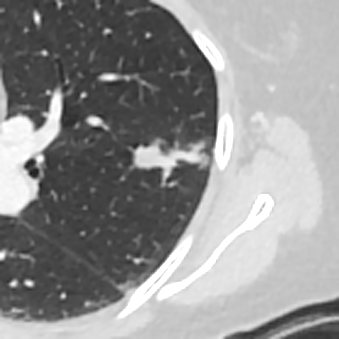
Thoracic CT, series of four enlarged axial images, cranial to caudal, lung window (level -500, width 1500 HU).
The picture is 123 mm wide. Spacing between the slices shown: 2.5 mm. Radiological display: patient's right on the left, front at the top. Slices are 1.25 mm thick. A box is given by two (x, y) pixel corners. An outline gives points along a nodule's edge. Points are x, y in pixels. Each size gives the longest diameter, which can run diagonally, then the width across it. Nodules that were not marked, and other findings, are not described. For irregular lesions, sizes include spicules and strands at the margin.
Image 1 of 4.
Solid mass in the lung, about 12 by 8 mm. It lies within (137, 151)-(167, 172).
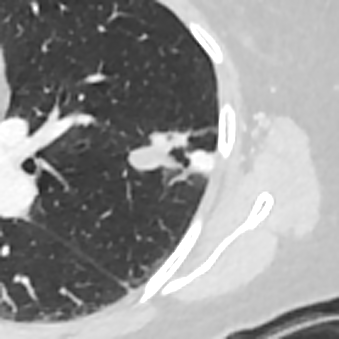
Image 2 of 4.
Solid mass in the lung, abutting the pleura, about 31 by 19 mm. Location on the image: (129, 132)-(214, 182).
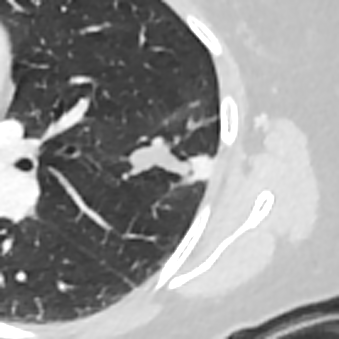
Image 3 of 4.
This slice shows a solid mass of about 33 by 15 mm in the lung, in contact with the chest wall pleura. It lies within (127, 144)-(216, 182).
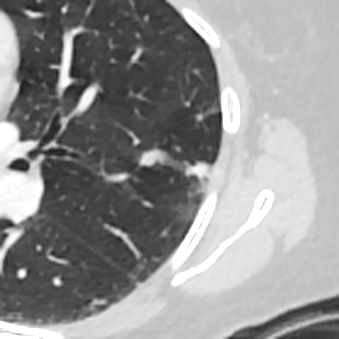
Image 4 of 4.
Solid mass in the lung, about 31 by 17 mm. Its outline runs through (132, 159) (138, 170) (160, 168) (191, 175) (188, 186) (193, 189) (209, 183) (216, 164) (195, 156) (182, 161) (162, 149) (159, 141).
Conclusion: Solid mass in the lung, up to 33 mm on these images.